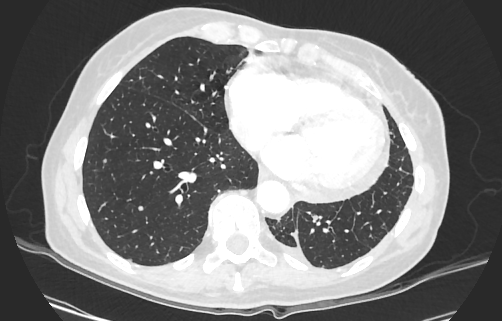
CT of the lungs with intravenous contrast, axial image, lung window.
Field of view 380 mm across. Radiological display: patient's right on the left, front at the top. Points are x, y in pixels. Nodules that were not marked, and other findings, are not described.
{"findings": "This slice shows three pulmonary nodules. (1) Pulmonary nodule, 4 mm, in the lower zone of the right lung, at (105, 161). (2) Pulmonary nodule, 5 mm, in the lower zone of the right lung, posterior, away from the chest wall, at (140, 208). (3) 3 mm pulmonary nodule in the right lower zone, away from the chest wall, at (151, 172).", "impression": "Three pulmonary nodules in the right lung, the largest 5 mm on this slice."}